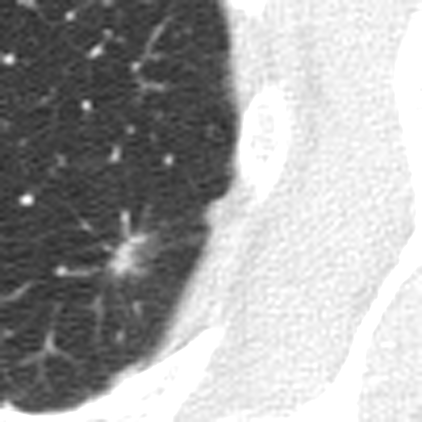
CT of the chest, six enlarged axial slices from top to bottom, lung window.
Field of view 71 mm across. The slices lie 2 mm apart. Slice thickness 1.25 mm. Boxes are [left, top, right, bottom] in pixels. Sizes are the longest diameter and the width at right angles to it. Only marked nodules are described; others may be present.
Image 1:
Solid nodule in the lung, about 0.8 x 0.4 cm. It lies within [109, 238, 143, 283].
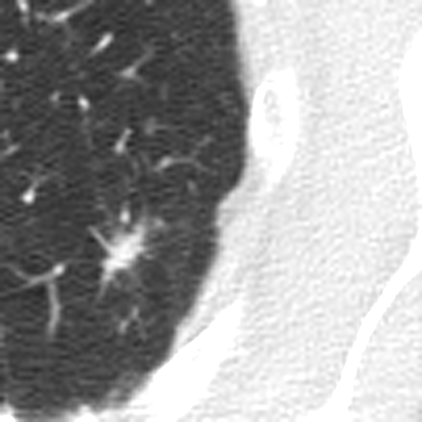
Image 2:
This slice shows a solid nodule of about 1.2 x 0.5 cm in the lung. Location on the image: [101, 223, 149, 283].
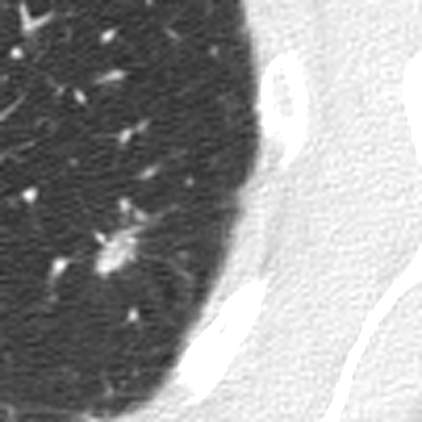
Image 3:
Solid nodule in the lung, about 1.0 x 0.5 cm. Its bounding box is [93, 230, 141, 279].
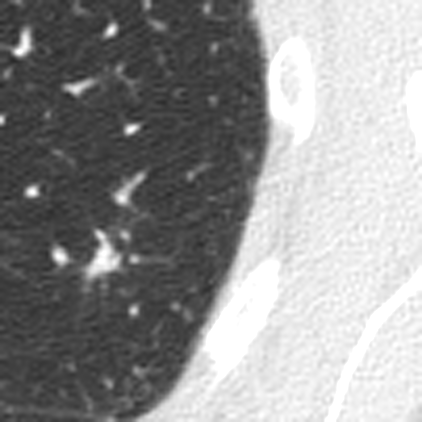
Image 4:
A solid nodule is seen in the lung; it measures about 0.9 x 0.6 cm on this slice. Position: [81, 234, 120, 283].
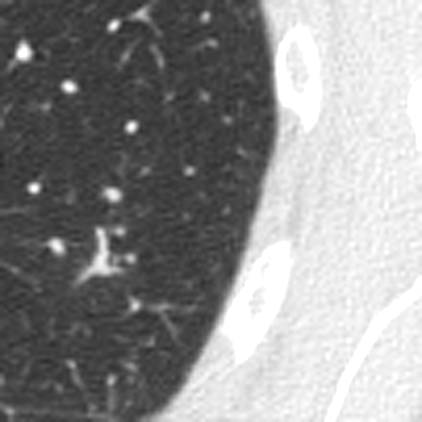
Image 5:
Solid nodule in the lung, about 0.9 x 0.6 cm. Location on the image: [81, 232, 120, 279].
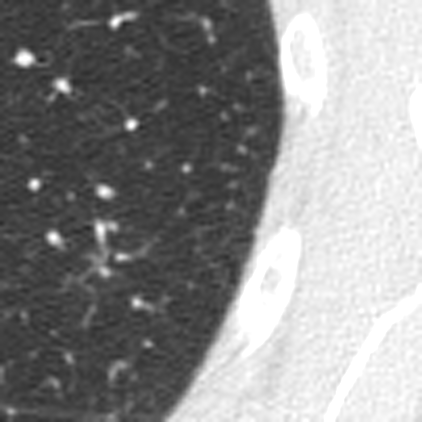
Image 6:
This slice shows a solid nodule of about 0.4 x 0.2 cm in the lung. This slice passes near its lower edge. Location on the image: [96, 257, 108, 277].
Conclusion: Solid nodule in the lung. It measures 1.2 x 0.5 cm on its widest slice and 13 mm from top to bottom, volume about 320 mm³.